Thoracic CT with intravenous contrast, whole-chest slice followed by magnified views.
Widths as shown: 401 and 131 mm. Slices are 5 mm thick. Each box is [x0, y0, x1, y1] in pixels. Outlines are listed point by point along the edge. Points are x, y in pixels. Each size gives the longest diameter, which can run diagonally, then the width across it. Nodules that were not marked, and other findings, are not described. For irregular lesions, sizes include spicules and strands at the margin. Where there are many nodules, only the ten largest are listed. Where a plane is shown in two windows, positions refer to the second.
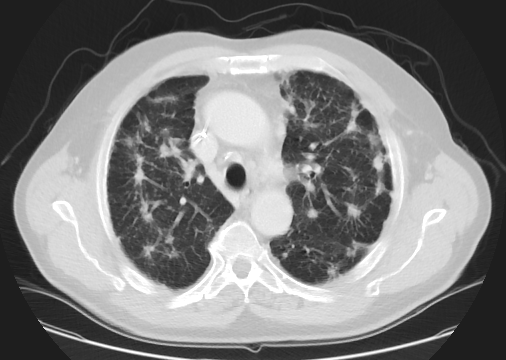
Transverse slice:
This slice shows many lesions. (1) 4.8 x 1.7 cm irregular mass or group of merging nodules in the right lung, subpleural, outline 138,128 134,137 127,136 123,140 135,155 136,169 133,177 134,185 137,185 138,188 144,178 144,169 142,165 144,158 136,152 140,141. (2) Lung nodule, 2.6 x 0.9 cm, in the right upper lung, away from the chest wall, within [140, 193, 153, 225]. (3) Lesion, 2.3 x 1.6 cm, in the right lung, subpleural, within [158, 139, 184, 157]. (4) 1.9 x 1.1 cm cluster of touching nodules or irregular nodule in the right upper zone, posteriorly, surrounded by aerated lung, within [164, 236, 179, 259]. (5) 2.2 x 1.2 cm lung nodule in the right upper lung, against the mediastinum or hilum, within [182, 159, 199, 182]. (6) 1.7 x 1.1 cm lung nodule in the upper zone of the left lung, anteriorly, against the mediastinum or hilum, within [283, 97, 296, 115]. (7) Irregular nodule or cluster of touching nodules, 2.6 x 1.4 cm, in the left lung, anterior, outline 353,102 352,102 351,117 346,134 352,134 354,132 363,130 358,128 355,125 355,120 359,113 355,108. (8) Lung nodule, 1.4 x 1.3 cm, in the left upper lung, surrounded by aerated lung, within [347, 205, 362, 219]. (9) Cluster of touching nodules or irregular nodule, 2.0 x 1.3 cm, in the left upper zone, posterior, within [347, 241, 368, 257]. (10) 1.6 x 0.8 cm solid lung nodule in the left lung, anteriorly, within [367, 132, 380, 149].
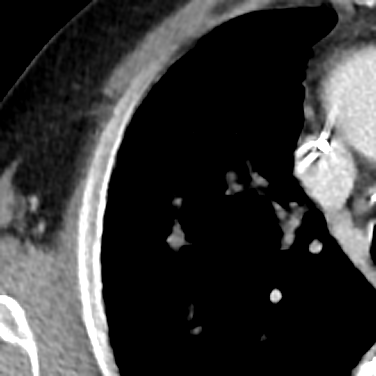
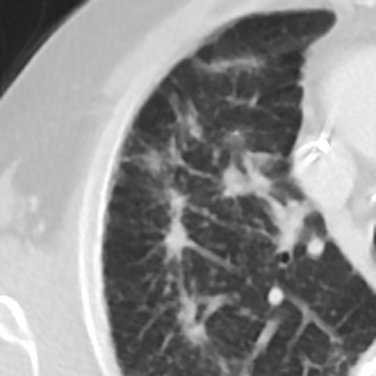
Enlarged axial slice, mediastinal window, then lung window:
At least six lesions are seen on this slice. (1) 4.8 x 1.7 cm irregular mass or group of merging nodules in the right lung, peripheral, outline 174,131 165,150 149,148 139,158 164,185 169,223 162,240 164,260 171,261 174,267 188,244 184,215 188,199 170,185 179,160. (2) Cluster of touching nodules or irregular nodule, 1.3 x 0.7 cm, in the right lung, subpleural, within [180, 103, 202, 138]. (3) Lung nodule, 2.6 x 0.9 cm, in the right lung, away from the chest wall, within [178, 279, 209, 351]. (4) 2.0 x 0.7 cm irregular nodule or cluster of touching nodules in the right lung, subpleural, within [210, 55, 266, 74]. (5) Lesion, 2.3 x 1.6 cm, in the right lung, close to the pleura, within [219, 155, 279, 197]. (6) Lung nodule, 2.2 x 1.2 cm, in the right lung, abutting the mediastinal or hilar structures, within [273, 201, 313, 254].
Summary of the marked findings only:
Multiple pulmonary lesions in both lungs.